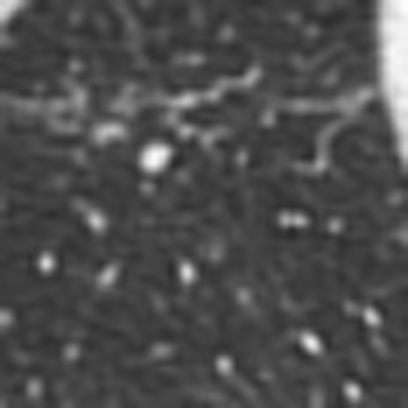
Chest CT, axial slice, magnified, lung window.
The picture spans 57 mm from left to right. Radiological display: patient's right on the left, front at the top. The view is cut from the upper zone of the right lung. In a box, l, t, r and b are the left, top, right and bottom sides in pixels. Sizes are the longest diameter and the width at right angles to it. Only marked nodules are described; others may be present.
- Findings: There is a pulmonary nodule in the right upper zone, away from the chest wall, measuring about 5 mm.
- Position: l=148, t=148, r=175, b=175.